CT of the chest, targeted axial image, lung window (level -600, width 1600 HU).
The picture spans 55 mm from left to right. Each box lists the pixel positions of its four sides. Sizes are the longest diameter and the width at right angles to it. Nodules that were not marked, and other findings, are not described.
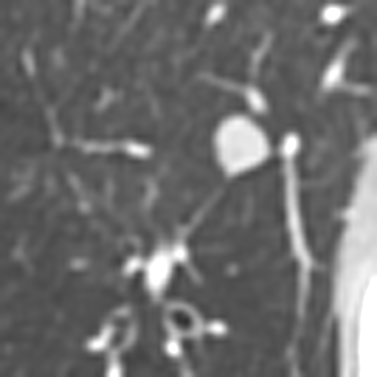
{"findings": "A solid nodule is seen in the lung; it measures about 7 mm on this slice.", "position": "left=225, top=120, right=263, bottom=168."}